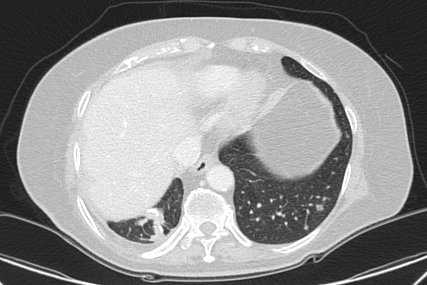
Thoracic CT, contrast-enhanced, axial image, lung window settings.
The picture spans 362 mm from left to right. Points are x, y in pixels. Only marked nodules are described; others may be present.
FINDINGS: There are two pulmonary nodules on this slice. (1) Nodule, 0.5 x 0.5 cm, in the left basal zone, posterior, close to the pleura, at (306, 228). (2) Nodule, 0.8 x 0.7 cm, in the left basal zone, posterior, close to the pleura, at (319, 208).
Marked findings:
Multiple pulmonary nodules in the left lung, up to 0.8 cm here.